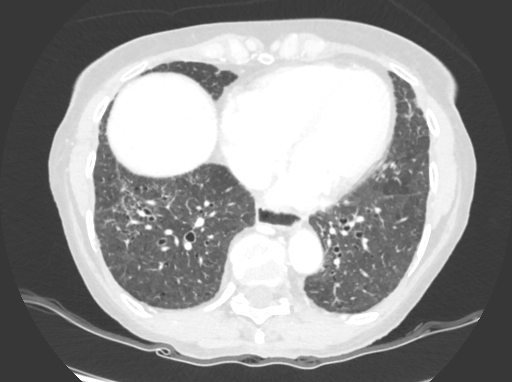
CT of the chest, contrast-enhanced, series of six axial images, cranial to caudal, lung window settings.
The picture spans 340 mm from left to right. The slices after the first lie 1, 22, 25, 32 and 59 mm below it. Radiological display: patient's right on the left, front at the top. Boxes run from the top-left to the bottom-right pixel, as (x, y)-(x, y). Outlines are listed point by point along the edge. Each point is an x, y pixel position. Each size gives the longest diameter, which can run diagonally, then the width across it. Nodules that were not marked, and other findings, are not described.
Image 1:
No nodule is recorded at this level.
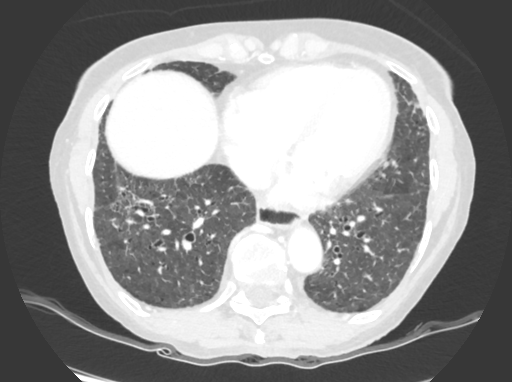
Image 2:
No nodule is marked on this slice.
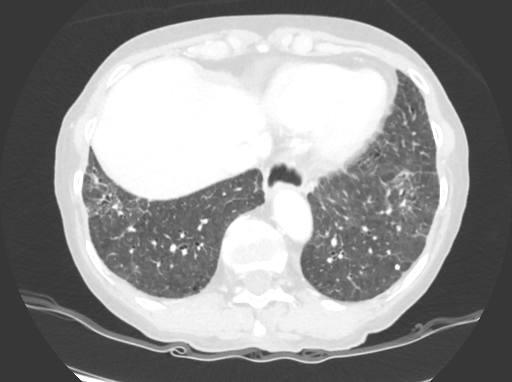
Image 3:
There is a solid nodule in the lower zone of the right lung, measuring about 10 by 6 mm. It is larger on the slices below. Position: (92, 173)-(99, 185).
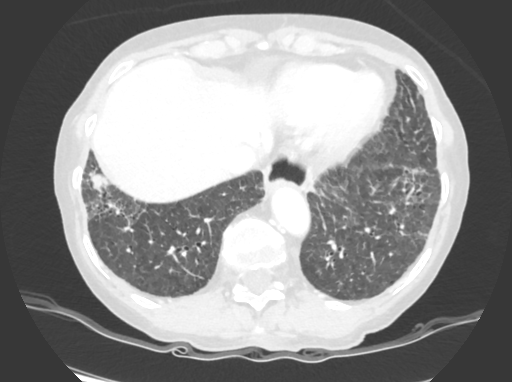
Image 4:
This slice shows a lobulated or irregular solid nodule of about 15 by 11 mm in the right lower zone. Outline: (90, 173) (94, 189) (101, 192) (101, 186) (103, 184) (108, 184) (106, 177).
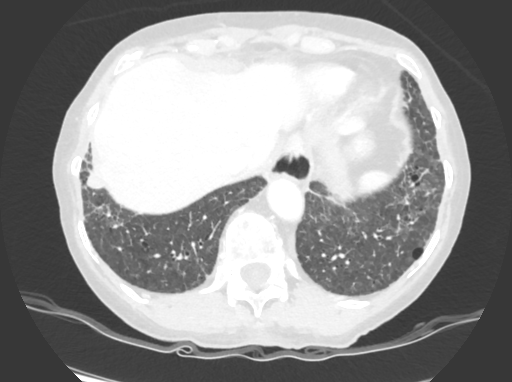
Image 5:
This slice shows a solid nodule of about 14 by 11 mm in the right lower zone. It is dense throughout, with no ground-glass part. Its edge follows (93, 169) (92, 171) (90, 171) (91, 175) (88, 181) (88, 186) (93, 188) (100, 188) (105, 184) (100, 175).
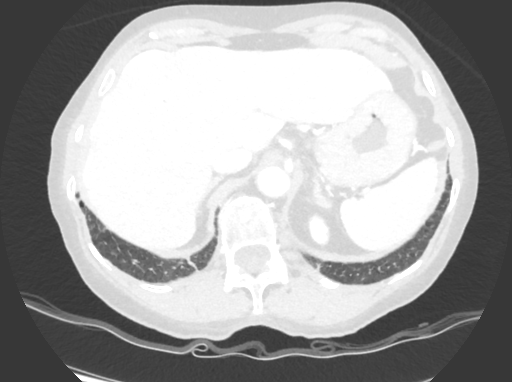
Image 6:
No nodule is marked on this slice.
IMPRESSION: Solid nodule in the lower zone of the right lung, up to 15 mm on these images.